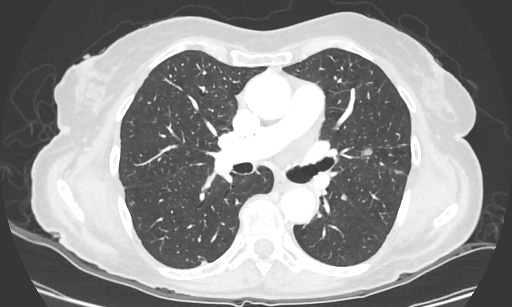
Thoracic CT, contrast-enhanced, axial image, lung window settings.
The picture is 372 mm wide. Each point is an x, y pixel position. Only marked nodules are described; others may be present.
- Findings: This slice shows two pulmonary nodules. (1) 0.6 x 0.5 cm nodule in the left mid lung, away from the chest wall, at (344, 197). (2) 0.7 x 0.5 cm solid nodule in the left mid zone, at (365, 152).
- Impression: Multiple pulmonary nodules in the left lung, up to 0.7 cm here.